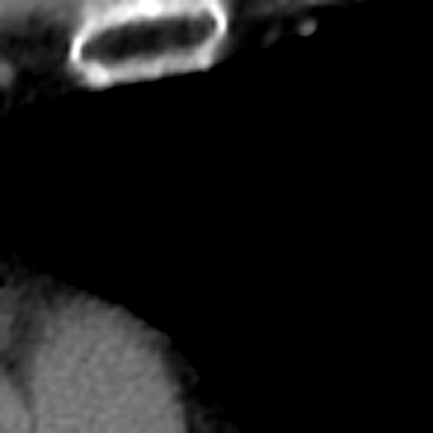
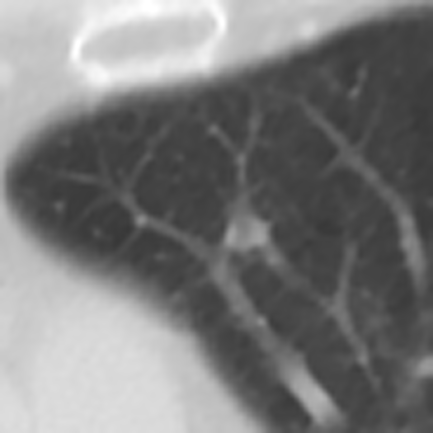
Chest CT, magnified axial slice, shown in a soft-tissue window and a lung window.
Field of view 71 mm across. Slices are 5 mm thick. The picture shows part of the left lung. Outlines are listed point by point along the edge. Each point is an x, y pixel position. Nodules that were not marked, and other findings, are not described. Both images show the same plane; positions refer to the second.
Findings: Ovoid pulmonary nodule in the left lung, surrounded by aerated lung, about 8 by 6 mm. Its edge follows 261,217 242,217 233,225 227,252 243,256 267,242 272,229.
Impression: Left lung: pulmonary nodule, mean diameter 7 mm.